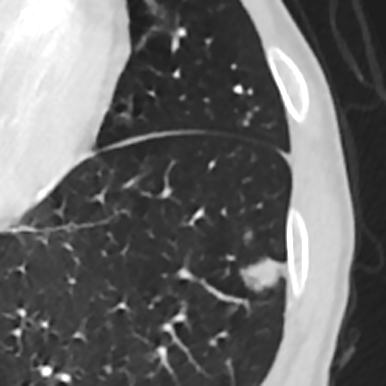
CT of the chest, axial image, magnified, lung window settings.
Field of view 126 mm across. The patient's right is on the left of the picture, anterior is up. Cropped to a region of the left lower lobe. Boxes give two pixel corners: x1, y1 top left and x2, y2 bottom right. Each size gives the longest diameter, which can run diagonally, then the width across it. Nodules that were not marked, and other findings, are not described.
Description: A solid nodule is seen in the left lower lobe; it measures about 16 by 12 mm on this slice. Position: x1=240 y1=255 x2=287 y2=291.